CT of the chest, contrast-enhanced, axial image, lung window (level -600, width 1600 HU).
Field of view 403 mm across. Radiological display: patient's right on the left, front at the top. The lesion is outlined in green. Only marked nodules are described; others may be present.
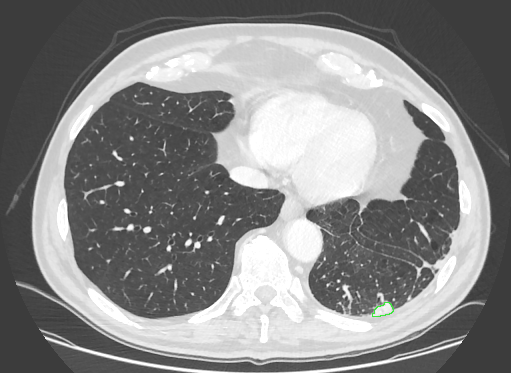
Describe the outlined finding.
A solid lesion is seen in the left lower lobe, posterior; it measures about 1.6 x 0.9 cm on this slice.